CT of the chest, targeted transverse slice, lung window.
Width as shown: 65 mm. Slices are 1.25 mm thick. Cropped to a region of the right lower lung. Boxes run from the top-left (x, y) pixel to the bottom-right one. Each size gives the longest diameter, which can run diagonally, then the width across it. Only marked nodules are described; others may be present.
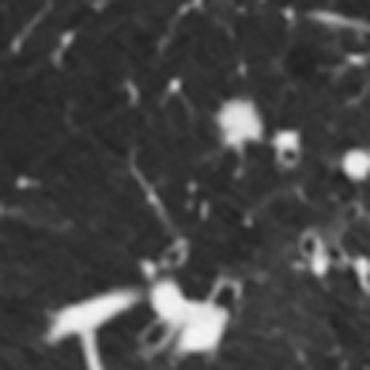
- Findings: This slice shows a solid pulmonary nodule of about 0.7 x 0.4 cm in the right lower lung.
- Position: (227, 106) to (255, 139).